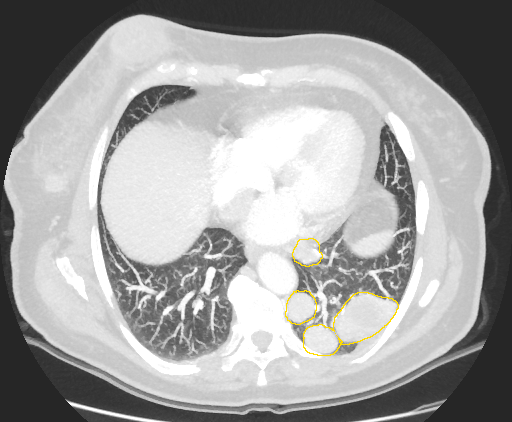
CT of the lungs with intravenous contrast, 9 mm axial MIP, lung window.
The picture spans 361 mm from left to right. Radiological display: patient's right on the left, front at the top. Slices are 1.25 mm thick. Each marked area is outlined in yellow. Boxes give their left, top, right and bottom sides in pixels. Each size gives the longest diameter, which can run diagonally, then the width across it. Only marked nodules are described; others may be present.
- Findings: Four lesions are seen on this projection. (1) Solid nodule, 24 by 21 mm, in the left lower lobe, posterior, within left=286, top=291, right=315, bottom=323. (2) 20 by 19 mm solid nodule in the left lower lobe, within left=293, top=239, right=321, bottom=265. (3) Solid nodule, 26 by 21 mm, in the left lower lobe, posterior, within left=304, top=325, right=339, bottom=354. (4) 48 by 31 mm solid mass in the left lower lobe, posterior, within left=334, top=293, right=397, bottom=343.
- Impression: Multiple pulmonary lesions in the left lung, up to 48 mm here.